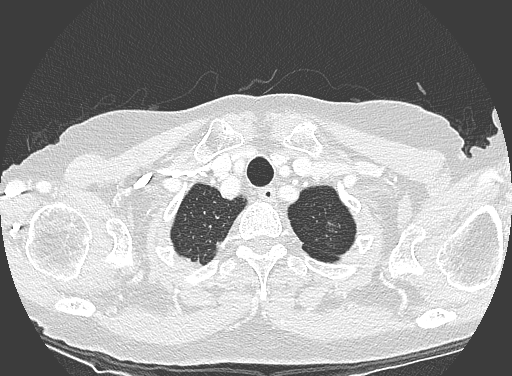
Thoracic CT with intravenous contrast, seven axial slices from top to bottom, lung window settings.
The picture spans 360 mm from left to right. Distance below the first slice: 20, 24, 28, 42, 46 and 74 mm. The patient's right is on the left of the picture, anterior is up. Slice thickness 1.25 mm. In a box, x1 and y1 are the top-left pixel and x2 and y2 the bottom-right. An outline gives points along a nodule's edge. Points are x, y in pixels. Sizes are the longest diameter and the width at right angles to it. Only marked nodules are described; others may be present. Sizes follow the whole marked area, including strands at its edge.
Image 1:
No nodule is recorded at this level.
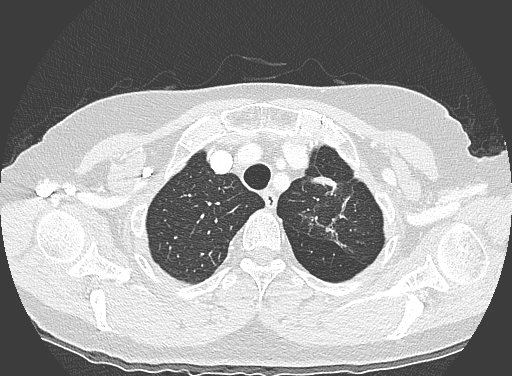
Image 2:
Solid mass in the left upper lobe, about 18 by 7 mm. Position: x1=312 y1=177 x2=336 y2=186.
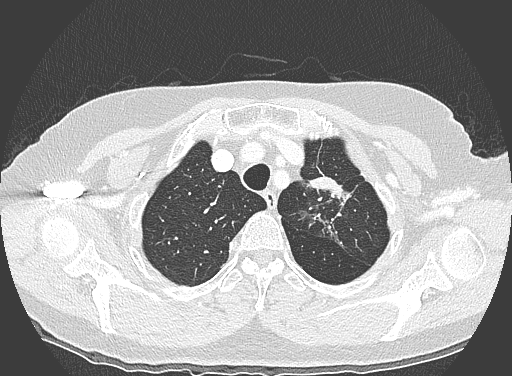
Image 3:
About 32 by 13 mm here. Its bounding box is x1=307 y1=177 x2=351 y2=200.
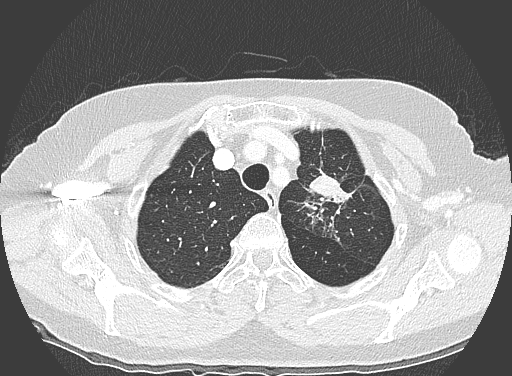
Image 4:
At this level it is about 32 by 20 mm. Its bounding box is x1=309 y1=171 x2=353 y2=203.
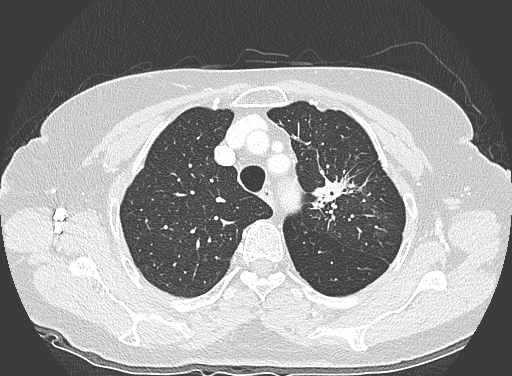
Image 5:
About 36 by 19 mm here. Its bounding box is x1=310 y1=175 x2=355 y2=209.
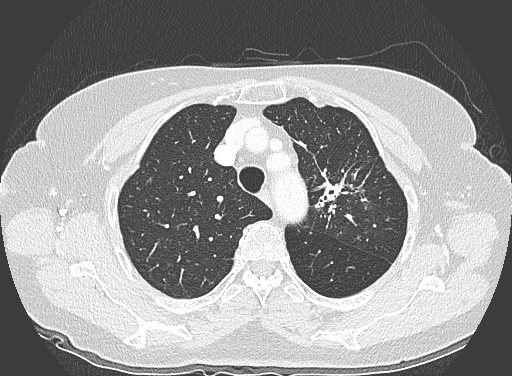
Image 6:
The mass measures about 33 by 20 mm here. Its edge follows 346,173 338,184 331,185 325,177 326,182 313,191 325,189 315,205 316,208 336,199 345,186 352,187 352,184 344,182.
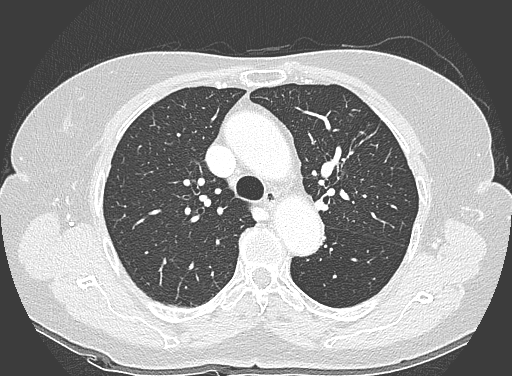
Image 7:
No nodule is marked on this slice.
Impression: Solid mass in the left upper lobe, up to 36 mm on these images.